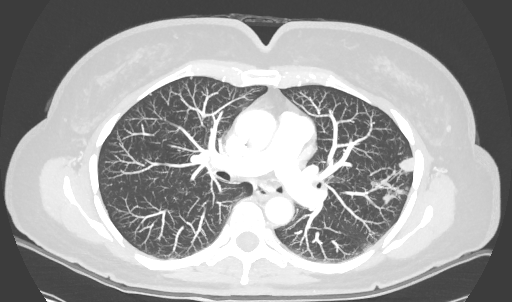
CT of the lungs with intravenous contrast, axial maximum intensity projection, 11 mm slab, lung window (level -600, width 1600 HU).
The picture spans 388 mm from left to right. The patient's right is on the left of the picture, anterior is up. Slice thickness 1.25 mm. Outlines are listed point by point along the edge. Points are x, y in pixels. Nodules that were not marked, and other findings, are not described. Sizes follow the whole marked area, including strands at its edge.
There are two pulmonary nodules on this projection. (1) 22 by 9 mm pulmonary nodule in the mid zone of the left lung, outline 408,188 400,189 397,187 392,194 386,194 382,198 384,204 387,204 393,198 398,199 397,195 407,194. (2) Solid pulmonary nodule, 13 by 12 mm, in the mid zone of the left lung, outline 413,157 407,158 399,164 400,168 405,172 412,172 414,168.